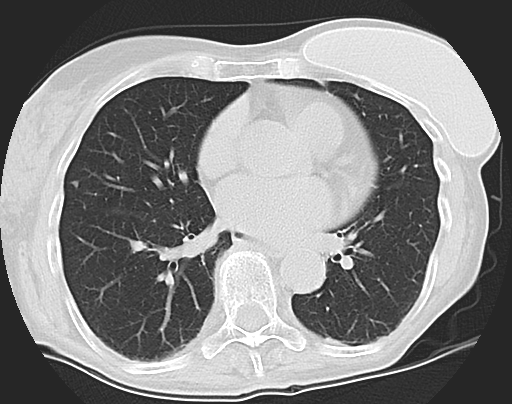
CT of the lungs, transverse slice, lung window.
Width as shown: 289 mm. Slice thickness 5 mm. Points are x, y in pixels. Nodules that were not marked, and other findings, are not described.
{"findings": "Pulmonary nodule in the right lung, subpleural, about 5 mm.", "appearance": "It lies about 4 mm from the chest wall pleura.", "position": "It lies at (75, 184).", "impression": "Pulmonary nodule in the right lung, mean diameter 5 mm."}